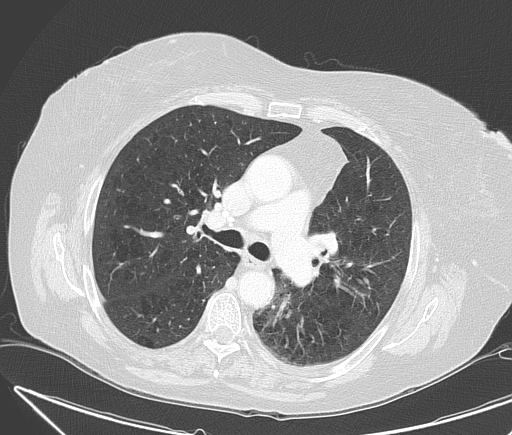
Chest CT, series of five axial images, cranial to caudal, lung window.
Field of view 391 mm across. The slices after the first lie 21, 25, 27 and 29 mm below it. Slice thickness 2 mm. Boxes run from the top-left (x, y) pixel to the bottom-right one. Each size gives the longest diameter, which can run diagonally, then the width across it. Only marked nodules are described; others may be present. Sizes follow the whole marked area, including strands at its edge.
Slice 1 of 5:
No nodule is recorded at this level.
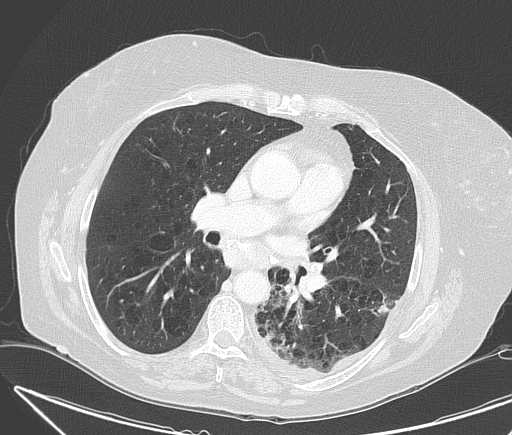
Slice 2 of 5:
Solid nodule in the left mid zone, posterior, about 0.8 x 0.7 cm. Its bounding box is (378, 304) to (388, 313).
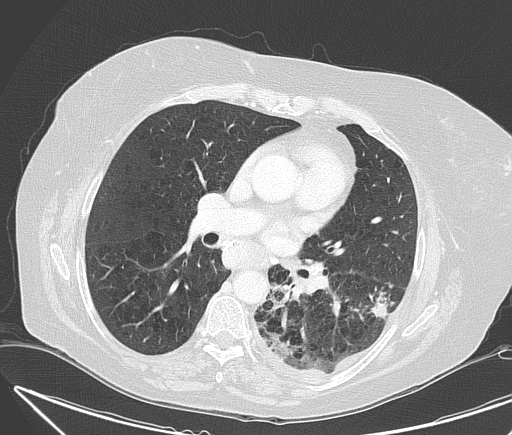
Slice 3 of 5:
About 2.1 x 1.4 cm here. Location on the image: (371, 292) to (389, 319).
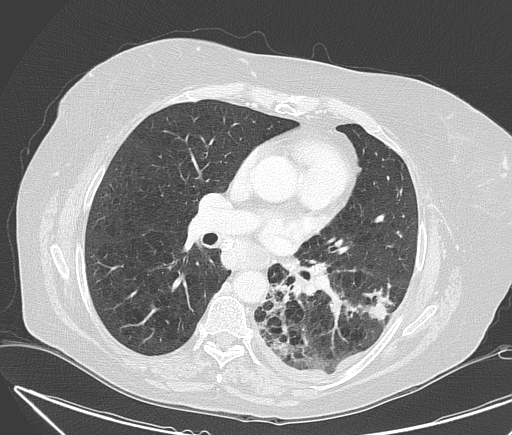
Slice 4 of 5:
The nodule measures about 2.4 x 2.1 cm here. It is largest on this slice. It is dense throughout, with no ground-glass part. Its bounding box is (363, 293) to (393, 320).
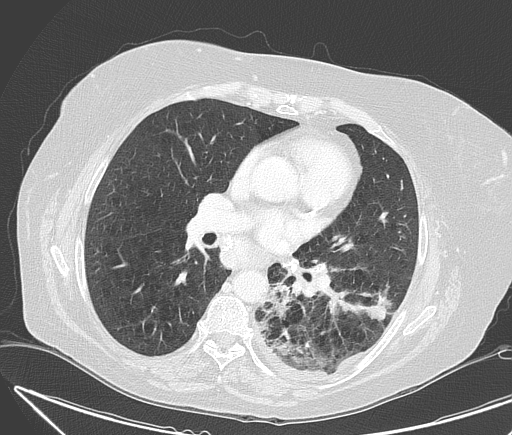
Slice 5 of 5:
The nodule measures about 2.2 x 1.6 cm here. Location on the image: (365, 296) to (392, 321).
Conclusion: Solid nodule in the mid zone of the left lung, up to 2.4 cm on these images.